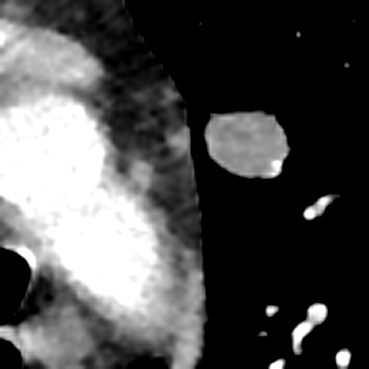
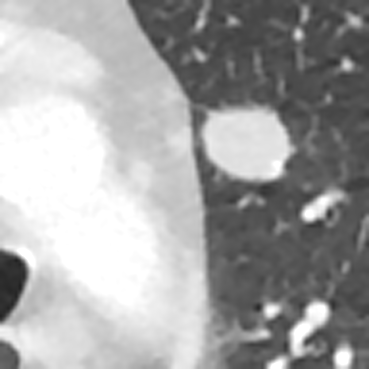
Chest CT, multiplanar views of a nodule.
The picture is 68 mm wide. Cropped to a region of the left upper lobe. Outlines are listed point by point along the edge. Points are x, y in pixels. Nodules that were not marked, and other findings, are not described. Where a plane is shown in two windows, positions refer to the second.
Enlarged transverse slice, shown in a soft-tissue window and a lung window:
There is a round solid nodule in the left upper lobe, measuring about 17 x 15 mm. It is dense throughout, with no ground-glass part. On the soft-tissue window it remains visible, about 60 HU. Its edge follows (212, 116) (204, 128) (204, 144) (209, 157) (230, 178) (259, 187) (283, 175) (291, 159) (291, 136) (278, 112) (228, 108).
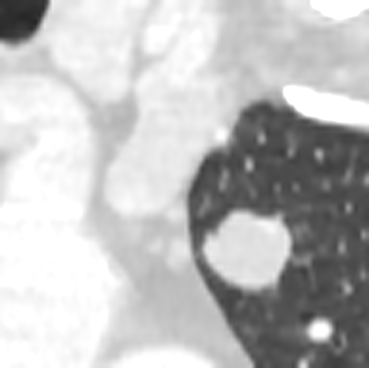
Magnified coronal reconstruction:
Solid nodule in the left upper lobe, about 17 x 16 mm. Its edge follows (243, 204) (228, 213) (220, 231) (207, 233) (205, 257) (221, 278) (245, 292) (261, 292) (279, 282) (291, 253) (291, 230) (276, 218) (260, 218) (251, 205).
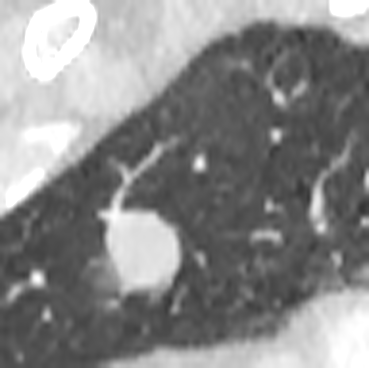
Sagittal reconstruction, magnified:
This plane shows a solid nodule of about 17 x 14 mm in the left upper lobe. Its edge follows (110, 211) (108, 254) (118, 261) (126, 283) (146, 292) (175, 277) (176, 228) (144, 204).
Summary: Solid nodule in the left upper lobe. It has a volume of about 1.7 mL and a craniocaudal extent of 16 mm.